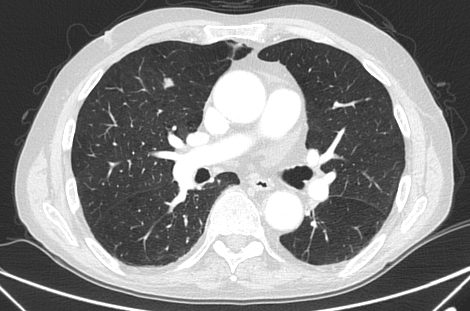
Thoracic CT, contrast-enhanced, axial image, lung window (level -550, width 1400 HU).
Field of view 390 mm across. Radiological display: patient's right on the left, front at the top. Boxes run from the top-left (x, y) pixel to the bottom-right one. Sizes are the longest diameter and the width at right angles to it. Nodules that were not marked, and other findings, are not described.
There is a nodule in the right mid zone, anterior, measuring about 8 mm. Location on the image: (164, 78) to (173, 87).